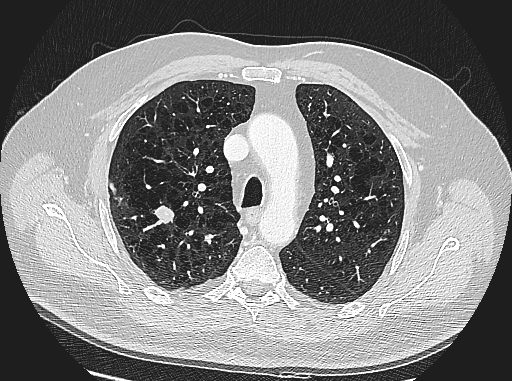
Thoracic CT, contrast-enhanced, transverse slice, lung window (level -450, width 1500 HU).
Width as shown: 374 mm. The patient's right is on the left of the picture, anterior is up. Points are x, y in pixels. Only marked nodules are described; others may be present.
On this image: This slice shows a solid pulmonary nodule of about 15 by 12 mm in the right upper lobe, surrounded by aerated lung. Location on the image: (164, 214).